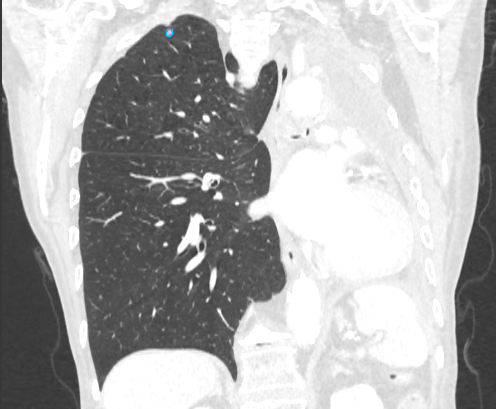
CT of the lungs, coronal reconstruction, lung window.
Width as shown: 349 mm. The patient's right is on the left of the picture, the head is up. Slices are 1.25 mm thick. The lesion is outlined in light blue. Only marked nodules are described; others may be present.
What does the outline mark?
This plane shows a nodule of about 4 mm in the right lung.